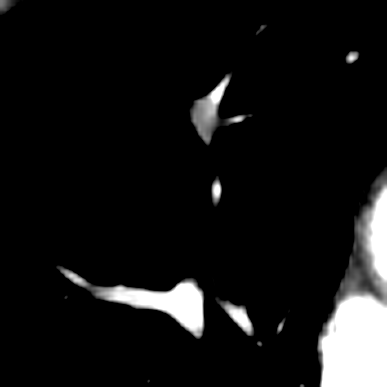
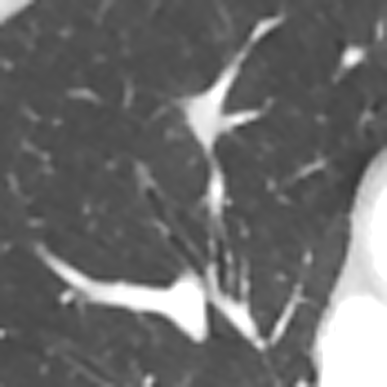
CT of the lungs, magnified axial image, shown in a soft-tissue window and a lung window.
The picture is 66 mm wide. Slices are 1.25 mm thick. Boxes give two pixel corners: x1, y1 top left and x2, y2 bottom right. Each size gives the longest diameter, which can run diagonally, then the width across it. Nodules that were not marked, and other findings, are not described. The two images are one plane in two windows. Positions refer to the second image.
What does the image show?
There is an ovoid solid nodule in the lung, away from the chest wall, measuring about 0.9 x 0.6 cm.
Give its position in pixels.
Location on the image: x1=187 y1=98 x2=221 y2=150.